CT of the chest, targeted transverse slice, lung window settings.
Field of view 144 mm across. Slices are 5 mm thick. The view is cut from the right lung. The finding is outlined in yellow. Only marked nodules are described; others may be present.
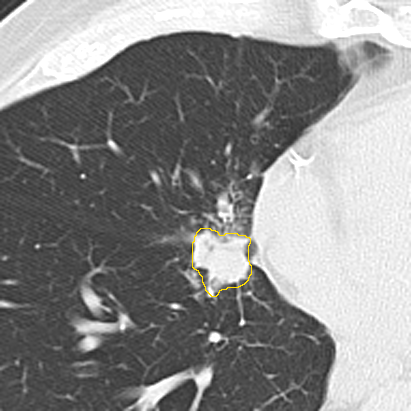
FINDINGS: Solid mass in the right lung, about 24 by 22 mm.